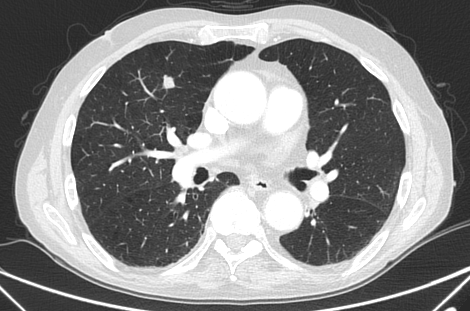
Thoracic CT with intravenous contrast, transverse slice, lung window settings.
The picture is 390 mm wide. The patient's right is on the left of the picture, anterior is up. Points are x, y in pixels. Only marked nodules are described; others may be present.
A nodule is seen in the mid zone of the right lung, anteriorly, away from the chest wall; it measures about 1.1 x 0.9 cm on this slice. Location on the image: (169, 82).